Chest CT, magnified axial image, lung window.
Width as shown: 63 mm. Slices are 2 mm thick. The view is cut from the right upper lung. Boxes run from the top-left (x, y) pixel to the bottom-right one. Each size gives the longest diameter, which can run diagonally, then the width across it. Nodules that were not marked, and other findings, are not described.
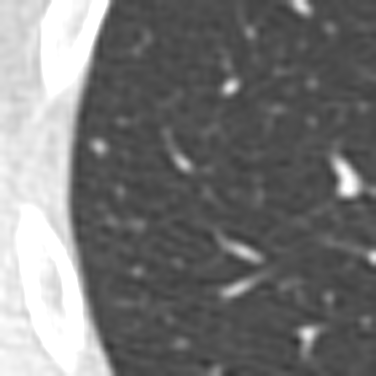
On this image: This slice shows a nodule of about 4 mm in the right upper lung. It lies within (91, 140) to (106, 160).